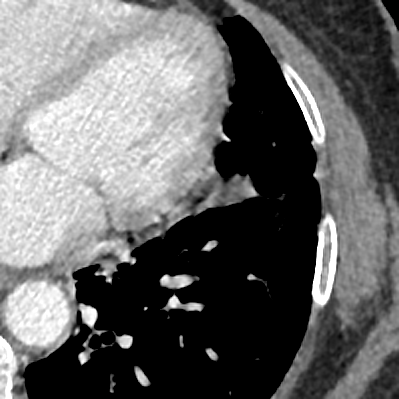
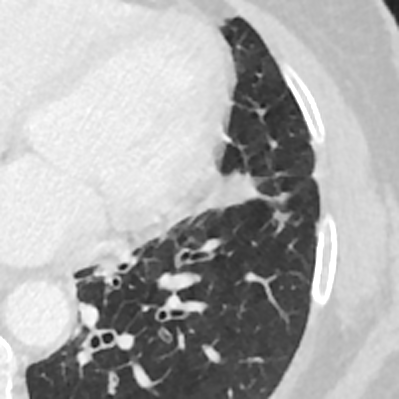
Chest CT, targeted axial image, mediastinal window, then lung window.
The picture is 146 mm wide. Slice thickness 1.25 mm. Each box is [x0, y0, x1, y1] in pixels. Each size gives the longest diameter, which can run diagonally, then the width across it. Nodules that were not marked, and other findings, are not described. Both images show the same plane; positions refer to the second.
On this image: This slice shows a solid nodule of about 2.9 x 1.6 cm in the lung. It is dense throughout, with no ground-glass part. It lies within [193, 169, 264, 219].
Conclusion: 2.9 cm solid nodule in the lung.